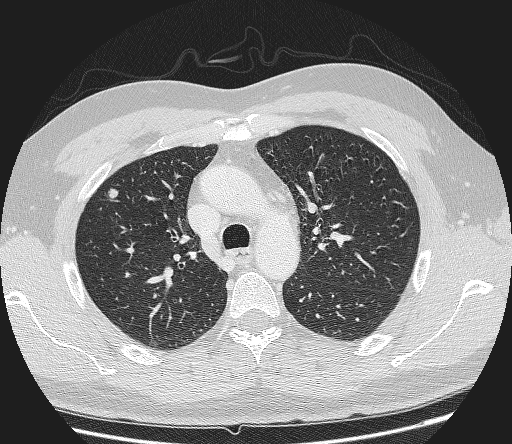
Chest CT with intravenous contrast, axial slice, lung window settings.
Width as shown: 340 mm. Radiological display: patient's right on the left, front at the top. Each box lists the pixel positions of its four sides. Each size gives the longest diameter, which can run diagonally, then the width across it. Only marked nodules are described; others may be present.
Solid lung nodule in the right upper lobe, anterior, peripheral, about 7 mm. It is of uniform soft-tissue density and hides the vessels within it. Its bounding box is left=108, top=189, right=117, bottom=198.